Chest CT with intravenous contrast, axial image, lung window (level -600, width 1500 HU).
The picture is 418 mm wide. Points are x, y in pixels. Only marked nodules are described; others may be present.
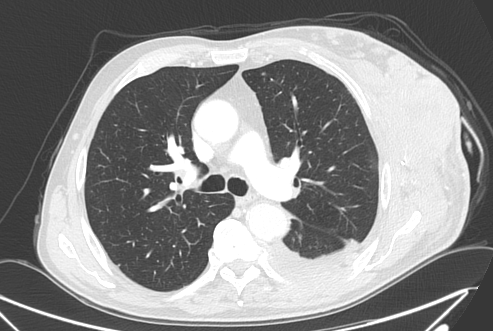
- Findings: This slice shows two pulmonary nodules. (1) Nodule, 3 mm, in the right lung, posteriorly, abutting the pleura, at (119, 265). (2) Nodule, 4 mm, in the left lung, anteriorly, at (264, 73).
- Impression: Two pulmonary nodules, one in each lung, the largest 4 mm on this slice.